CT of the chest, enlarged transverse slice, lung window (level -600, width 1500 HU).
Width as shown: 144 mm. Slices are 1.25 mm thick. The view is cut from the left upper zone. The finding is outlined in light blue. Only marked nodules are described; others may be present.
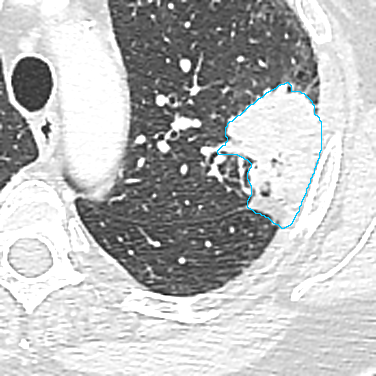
On this image: Solid mass in the left upper zone, against the costal pleura, about 5.5 x 3.8 cm.